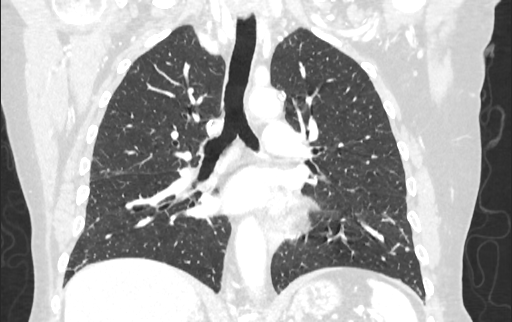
CT of the lungs with intravenous contrast, coronal reformatted image, lung window settings.
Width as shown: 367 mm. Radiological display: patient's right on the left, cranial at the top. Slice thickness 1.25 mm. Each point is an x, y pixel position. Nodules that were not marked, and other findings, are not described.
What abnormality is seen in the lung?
There is a lung nodule in the lower zone of the left lung, measuring about 4 mm.
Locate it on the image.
Position: (408, 249).